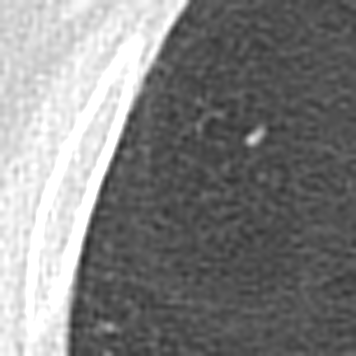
Chest CT, axial slice, magnified, lung window (level -600, width 1500 HU).
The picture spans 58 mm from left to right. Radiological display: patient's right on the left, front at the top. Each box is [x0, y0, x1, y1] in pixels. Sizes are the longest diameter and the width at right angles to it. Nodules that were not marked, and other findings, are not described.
Nodule in the lung, about 6 x 3 mm. Location on the image: [241, 122, 270, 147].